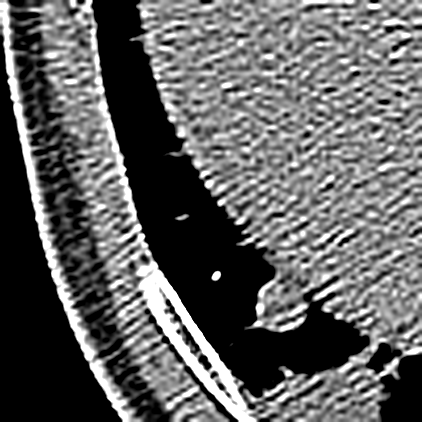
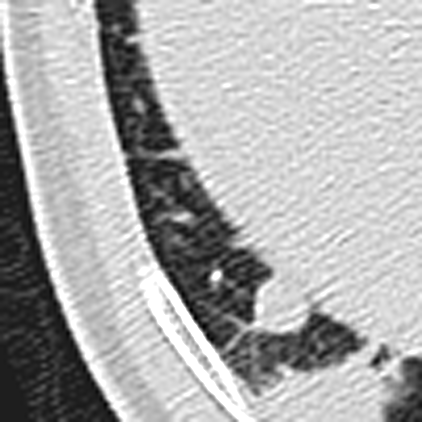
Chest CT, magnified transverse slice, shown in a soft-tissue window and a lung window.
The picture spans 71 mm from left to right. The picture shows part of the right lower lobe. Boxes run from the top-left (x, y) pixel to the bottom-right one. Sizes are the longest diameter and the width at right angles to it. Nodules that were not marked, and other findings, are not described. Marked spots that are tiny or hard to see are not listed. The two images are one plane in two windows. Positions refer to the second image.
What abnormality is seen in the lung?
Solid pulmonary nodule in the right lower lobe, about 10 x 10 mm.
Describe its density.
It is of uniform soft-tissue density and hides the vessels within it.
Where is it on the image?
Location on the image: (255, 284) to (312, 340).